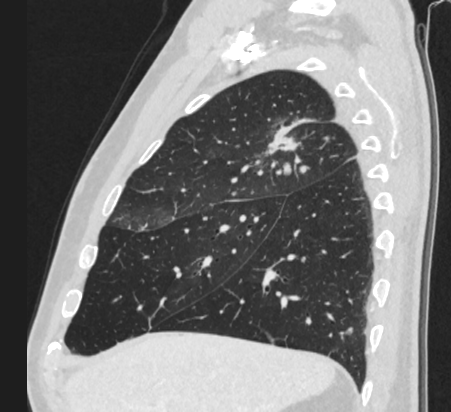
CT of the chest, contrast-enhanced, sagittal reformat, lung window settings.
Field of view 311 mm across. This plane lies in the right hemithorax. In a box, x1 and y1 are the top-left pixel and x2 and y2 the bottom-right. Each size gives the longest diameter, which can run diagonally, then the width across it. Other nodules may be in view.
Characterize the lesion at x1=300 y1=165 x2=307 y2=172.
Solid nodule in the right upper lobe, about 6 mm. It is dense throughout, with no ground-glass part.
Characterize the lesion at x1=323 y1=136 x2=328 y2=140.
Nodule in the right upper zone, posterior, about 4 mm.